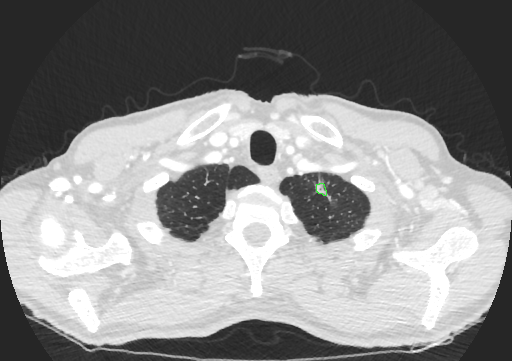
Thoracic CT, contrast-enhanced, axial image, lung window (level -500, width 1500 HU).
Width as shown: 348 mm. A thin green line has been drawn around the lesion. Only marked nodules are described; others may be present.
FINDINGS: There is a solid pulmonary nodule in the left apical lung, measuring about 9 x 6 mm.